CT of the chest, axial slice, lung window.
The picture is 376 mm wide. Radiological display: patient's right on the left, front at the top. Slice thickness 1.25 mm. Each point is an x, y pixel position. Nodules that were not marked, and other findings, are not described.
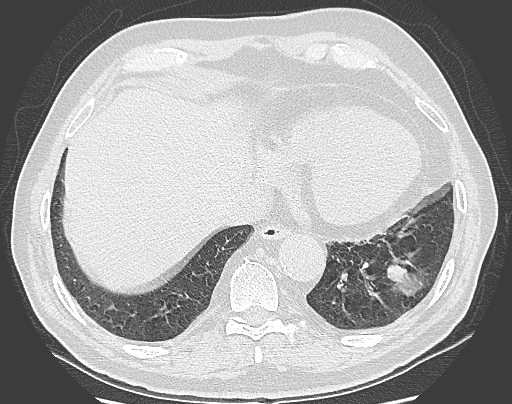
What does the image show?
This slice shows a solid mass of about 28 by 18 mm in the left lower lobe. It is larger on the slices below.
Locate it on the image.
Position: (407, 283).